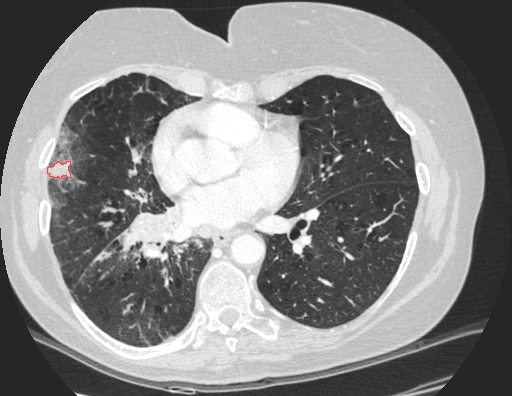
CT of the chest with intravenous contrast, axial image, lung window settings.
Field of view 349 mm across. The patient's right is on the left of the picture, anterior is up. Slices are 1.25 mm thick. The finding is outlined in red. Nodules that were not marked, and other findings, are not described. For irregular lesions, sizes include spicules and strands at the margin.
On this image: A solid pulmonary nodule is seen in the right lung; it measures about 16 by 12 mm on this slice.